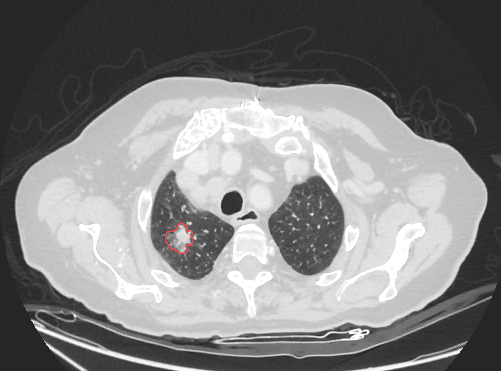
Thoracic CT, contrast-enhanced, axial image, lung window settings.
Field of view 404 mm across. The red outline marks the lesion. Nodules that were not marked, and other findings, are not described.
On this image: Solid nodule in the right apical lung, subpleural, about 23 x 21 mm.
IMPRESSION: Solid nodule in the right apical zone, 23 mm.